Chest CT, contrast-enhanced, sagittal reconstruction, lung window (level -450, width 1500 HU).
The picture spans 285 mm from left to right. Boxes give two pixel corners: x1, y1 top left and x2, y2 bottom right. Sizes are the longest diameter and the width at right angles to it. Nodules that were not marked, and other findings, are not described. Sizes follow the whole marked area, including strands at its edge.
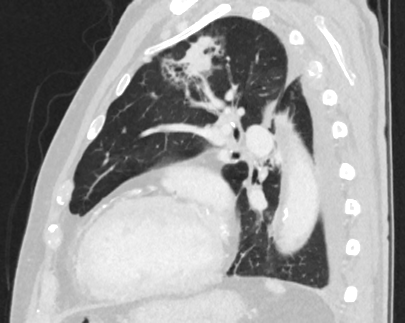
This plane shows an irregular mass or group of merging nodules of about 33 by 24 mm in the upper zone. It is of uniform soft-tissue density and hides the vessels within it. Its bounding box is x1=174 y1=40 x2=214 y2=73.